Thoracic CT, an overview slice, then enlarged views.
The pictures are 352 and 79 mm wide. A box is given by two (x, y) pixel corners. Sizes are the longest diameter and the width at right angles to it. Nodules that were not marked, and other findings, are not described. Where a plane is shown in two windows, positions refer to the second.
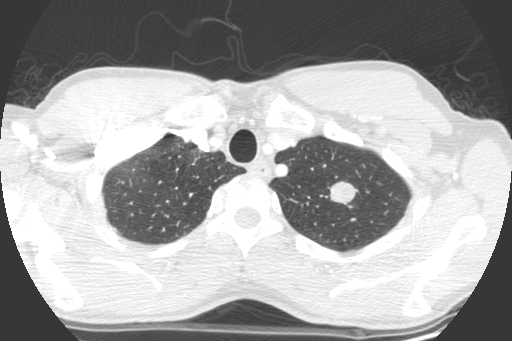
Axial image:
There is a solid nodule in the left upper zone, away from the chest wall, measuring about 20 by 16 mm. Its bounding box is (330, 182)-(355, 205).
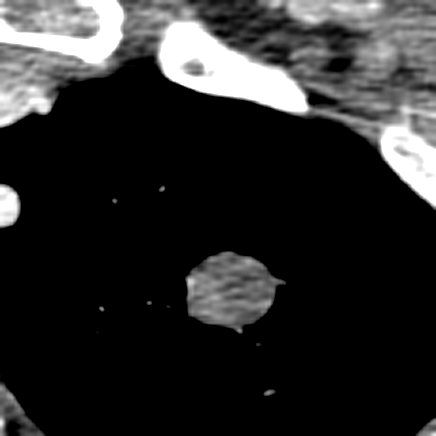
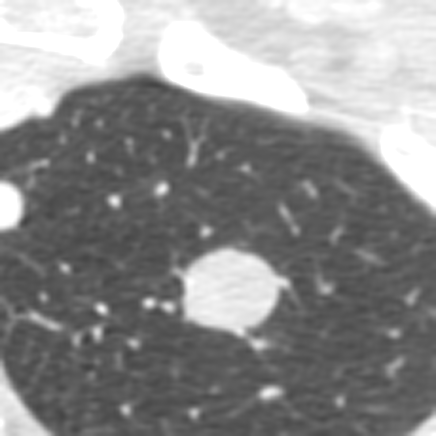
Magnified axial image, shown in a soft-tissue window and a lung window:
Solid nodule in the lung, away from the chest wall, about 20 by 16 mm. It is of uniform soft-tissue density and hides the vessels within it. Location on the image: (182, 250)-(280, 339).
IMPRESSION: Solid nodule in the left upper zone, up to 20 mm on these images.